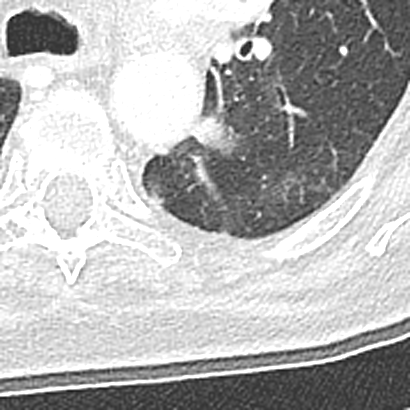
CT of the chest, seven magnified axial slices from top to bottom, lung window settings.
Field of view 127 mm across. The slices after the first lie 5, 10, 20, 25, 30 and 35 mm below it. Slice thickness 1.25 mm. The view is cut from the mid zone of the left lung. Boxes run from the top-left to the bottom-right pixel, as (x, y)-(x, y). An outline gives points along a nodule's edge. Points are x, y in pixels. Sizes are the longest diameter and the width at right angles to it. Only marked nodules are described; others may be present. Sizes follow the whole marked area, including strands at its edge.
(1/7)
This slice shows a solid mass of about 12 x 10 mm in the left mid zone. This slice passes near its upper edge. Position: (192, 119)-(230, 152).
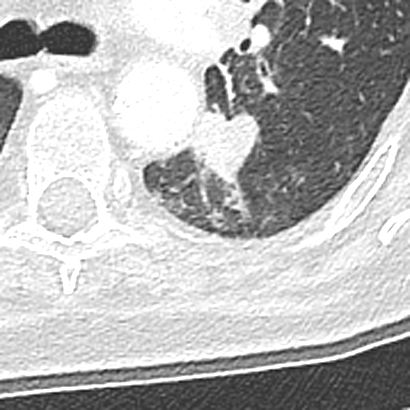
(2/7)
At this level it is about 23 x 22 mm. It lies within (192, 115)-(260, 182).
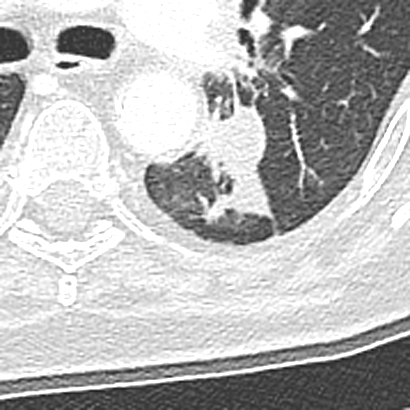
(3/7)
At this level it is about 41 x 27 mm. It is of uniform soft-tissue density and hides the vessels within it. Position: (199, 96)-(269, 223).
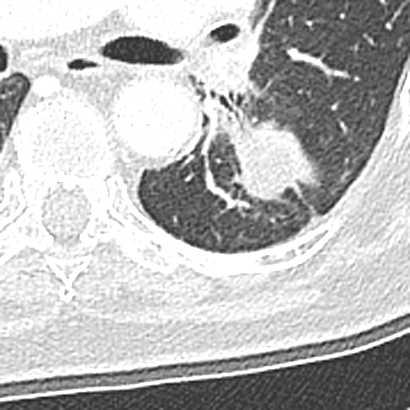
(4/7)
The mass measures about 35 x 22 mm here. It lies within (225, 121)-(320, 205).
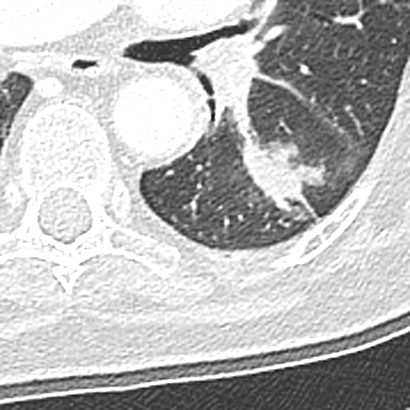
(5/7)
At this level it is about 28 x 20 mm. Location on the image: (241, 138)-(327, 210).
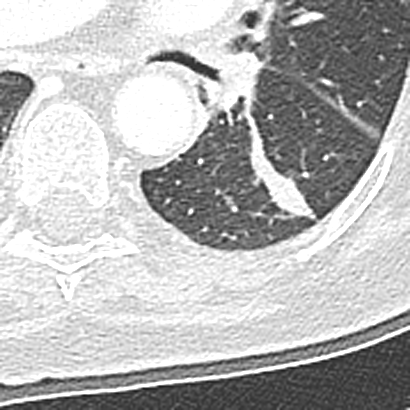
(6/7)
The elongated opacity measures about 34 x 10 mm here. It is larger on the slices above. Its outline runs through (250, 131) (252, 165) (265, 181) (273, 200) (312, 219) (313, 210) (303, 190) (267, 170) (258, 150) (258, 134).
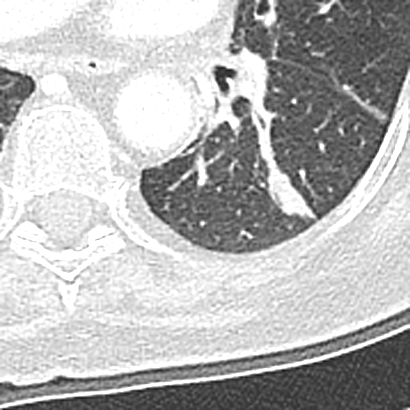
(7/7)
About 21 x 10 mm here. It is larger on the slices above. Its edge follows (272, 160) (270, 190) (275, 211) (278, 214) (314, 214) (312, 206) (295, 198).
Impression: Solid mass in the mid zone of the left lung. It is 41 x 27 mm at its widest and spans 38 mm craniocaudally. A lung mass over 3 cm is treated as cancer until proven otherwise and usually needs PET/CT and tissue sampling.